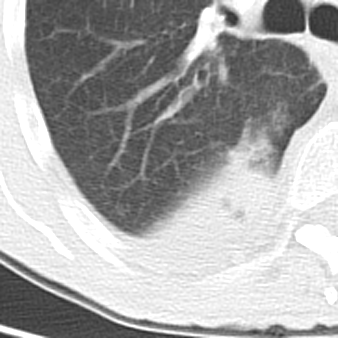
CT of the lungs, magnified transverse slice, lung window (level -600, width 1500 HU).
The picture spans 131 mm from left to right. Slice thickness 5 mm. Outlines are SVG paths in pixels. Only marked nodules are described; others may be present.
FINDINGS: There is a solid mass in the lung, measuring about 55 by 30 mm. Outline: M272 181L258 169L239 163H230L212 178L199 195L184 203L141 236L185 250H217L241 239L251 226Z.